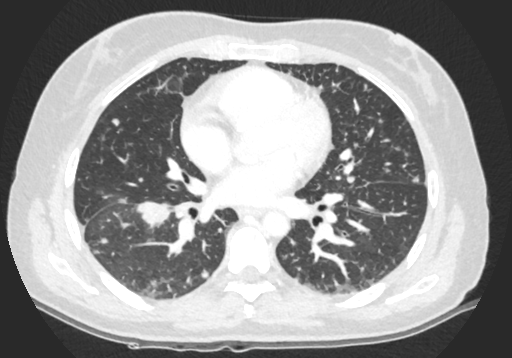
CT of the chest, contrast-enhanced, series of seven axial images, cranial to caudal, lung window (level -550, width 1400 HU).
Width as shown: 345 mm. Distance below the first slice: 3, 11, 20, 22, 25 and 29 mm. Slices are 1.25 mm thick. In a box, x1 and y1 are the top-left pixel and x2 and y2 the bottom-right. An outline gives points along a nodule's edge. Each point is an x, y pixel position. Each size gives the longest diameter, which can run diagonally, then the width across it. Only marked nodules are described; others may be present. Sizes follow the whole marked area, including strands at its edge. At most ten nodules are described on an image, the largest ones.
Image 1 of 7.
This slice shows many nodules. (1) 6 by 4 mm nodule in the right lung, posterior, peripheral, within x1=100 y1=239 x2=109 y2=244. (2) 6 mm nodule in the right lung, anterior, close to the pleura, within x1=111 y1=119 x2=119 y2=127. (3) Nodule, 6 by 4 mm, in the right lung, surrounded by aerated lung, within x1=118 y1=198 x2=126 y2=203. (4) Solid nodule, 24 by 18 mm, in the right lower lobe, within x1=136 y1=201 x2=171 y2=228. (5) 6 by 4 mm nodule in the right lung, posterior, close to the pleura, within x1=151 y1=281 x2=158 y2=288. (6) 7 by 5 mm nodule in the right lung, posteriorly, within x1=201 y1=269 x2=208 y2=279. (7) Nodule, 4 mm, in the left lung, posteriorly, at (285, 257). (8) 4 mm nodule in the left mid lung, posterior, at (293, 242). (9) 6 mm nodule in the left lung, surrounded by aerated lung, within x1=347 y1=177 x2=354 y2=183. (10) Nodule, 5 mm, in the left lung, subpleural, within x1=412 y1=177 x2=419 y2=183.
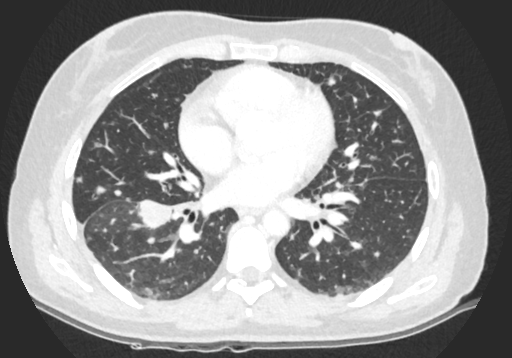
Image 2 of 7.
Numerous pulmonary lesions are seen on this slice. (1) Nodule, 4 mm, in the right lung, abutting the pleura, at (79, 180). (2) 7 by 5 mm nodule in the right lung, away from the chest wall, within x1=97 y1=187 x2=106 y2=195. (3) Nodule, 6 mm, in the right lung, surrounded by aerated lung, within x1=114 y1=190 x2=122 y2=196. (4) 6 by 4 mm nodule in the right lung, posteriorly, away from the chest wall, within x1=148 y1=238 x2=155 y2=243. (5) Group of merging nodules or irregular mass, 37 by 21 mm, in the right lower lobe, within x1=138 y1=199 x2=190 y2=228. (6) Nodule, 5 mm, in the right lung, anterior, at (166, 124). (7) Cluster of touching nodules or irregular nodule, 5 mm, in the right lung, within x1=216 y1=216 x2=223 y2=221. (8) Nodule, 6 mm, in the left lung, anterior, peripheral, within x1=329 y1=77 x2=336 y2=86. (9) Nodule, 5 mm, in the left lung, anterior, within x1=373 y1=111 x2=380 y2=117. (10) Nodule, 5 mm, in the left lung, posteriorly, at (377, 254).
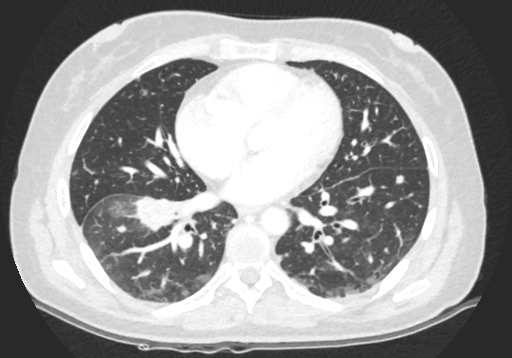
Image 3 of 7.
At least five lesions are seen on this slice. (1) Nodule, 8 by 6 mm, in the right lung, away from the chest wall, within x1=115 y1=224 x2=126 y2=232. (2) Group of merging nodules or irregular mass, 43 by 25 mm, in the right lower lobe, within x1=133 y1=196 x2=193 y2=232. (3) 3 mm nodule in the left lung, posterior, at (286, 255). (4) Nodule, 7 by 4 mm, in the left lung, posteriorly, within x1=341 y1=237 x2=349 y2=243. (5) 7 mm nodule in the left lung, surrounded by aerated lung, within x1=395 y1=175 x2=404 y2=184.
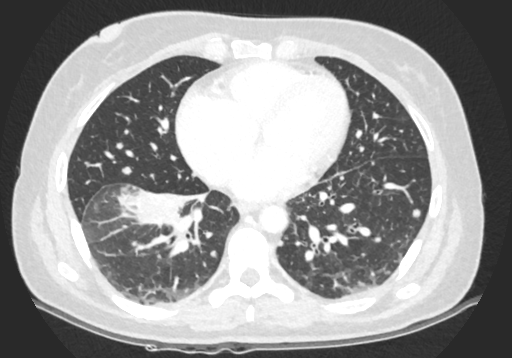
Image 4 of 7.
At least ten lesions are seen on this slice. (1) 5 mm nodule in the lower zone of the right lung, away from the chest wall, within x1=116 y1=142 x2=123 y2=149. (2) 4 mm nodule in the right lower zone, surrounded by aerated lung, at (126, 132). (3) 8 mm nodule in the right lower zone, surrounded by aerated lung, within x1=121 y1=166 x2=132 y2=175. (4) 4 mm nodule in the right lower lung, posteriorly, at (135, 243). (5) 51 by 34 mm irregular mass or group of merging nodules in the right lower lobe, within x1=137 y1=190 x2=207 y2=229. (6) Nodule, 5 mm, in the lower zone of the right lung, posterior, within x1=211 y1=251 x2=217 y2=258. (7) 4 mm nodule in the right lower zone, at (229, 208). (8) 5 mm nodule in the lower zone of the left lung, posteriorly, at (282, 243). (9) Nodule, 4 mm, in the lower zone of the left lung, surrounded by aerated lung, at (342, 179). (10) 7 mm nodule in the left lower zone, subpleural, within x1=412 y1=209 x2=420 y2=218.
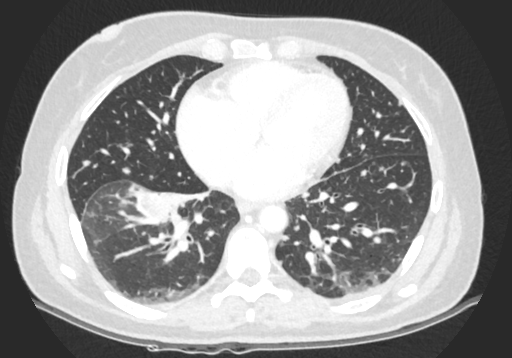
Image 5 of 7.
At least ten lesions are seen on this slice. (1) 6 mm nodule in the lower zone of the right lung, subpleural, within x1=82 y1=160 x2=91 y2=166. (2) Nodule, 3 mm, in the right lower zone, anteriorly, away from the chest wall, at (118, 122). (3) Nodule, 6 mm, in the right lower zone, within x1=123 y1=167 x2=131 y2=174. (4) Group of merging nodules or irregular mass, 54 by 27 mm, in the right lower lobe, within x1=130 y1=184 x2=210 y2=224. (5) 4 mm nodule in the lower zone of the left lung, posteriorly, at (280, 261). (6) Nodule, 6 by 4 mm, in the left lower lung, posterior, within x1=282 y1=235 x2=290 y2=241. (7) Nodule, 5 mm, in the left lower zone, within x1=294 y1=225 x2=300 y2=231. (8) Nodule, 4 mm, in the lower zone of the left lung, at (339, 160). (9) Nodule, 6 mm, in the lower zone of the left lung, posterior, away from the chest wall, within x1=373 y1=237 x2=380 y2=244. (10) 4 by 2 mm nodule in the left lower zone, anteriorly, abutting the pleura, at (400, 104).
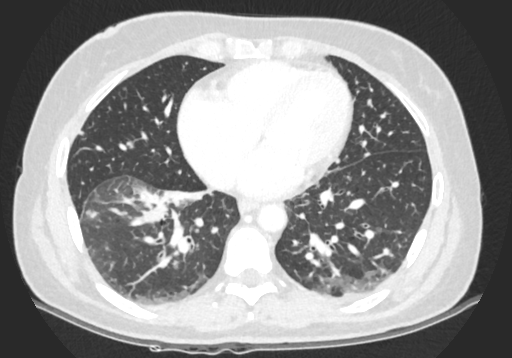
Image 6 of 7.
At least nine lesions are seen on this slice. (1) 9 by 6 mm nodule in the lower zone of the right lung, close to the pleura, within x1=86 y1=210 x2=98 y2=218. (2) 63 by 28 mm group of merging nodules or irregular mass in the right lower lobe, within x1=122 y1=185 x2=214 y2=225. (3) 4 mm nodule in the right lower zone, posteriorly, at (176, 267). (4) Irregular mass or group of merging nodules, 33 by 15 mm, in the right lower lobe, within x1=169 y1=207 x2=191 y2=254. (5) 4 mm nodule in the right lower lung, at (196, 230). (6) Nodule, 5 mm, in the left lower lung, away from the chest wall, within x1=300 y1=213 x2=306 y2=219. (7) 5 mm nodule in the left lower zone, at (338, 161). (8) Nodule, 4 mm, in the left lower zone, at (367, 154). (9) 6 by 4 mm nodule in the left lower lung, posteriorly, peripheral, within x1=383 y1=248 x2=390 y2=255.
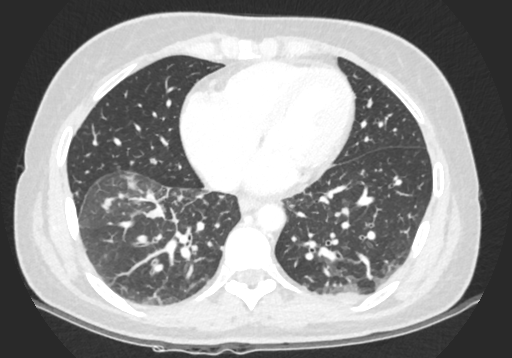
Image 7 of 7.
At least seven nodules are seen on this slice. (1) Nodule, 6 mm, in the right lower lung, within x1=104 y1=199 x2=112 y2=206. (2) Nodule, 4 mm, in the right lower lung, at (151, 160). (3) 23 by 15 mm irregular nodule or cluster of touching nodules in the right lower lobe, outline 140,196 139,201 150,201 156,205 155,209 149,212 146,217 154,219 160,216 164,219 163,213 151,191 147,192 145,198. (4) 4 mm nodule in the right lower lung, posteriorly, at (210, 244). (5) Nodule, 4 mm, in the lower zone of the right lung, posterior, at (222, 247). (6) 7 by 5 mm nodule in the left lower zone, away from the chest wall, within x1=342 y1=207 x2=350 y2=216. (7) Nodule, 5 by 3 mm, in the left lower zone, at (363, 170).
Impression: Multiple pulmonary lesions in both lungs.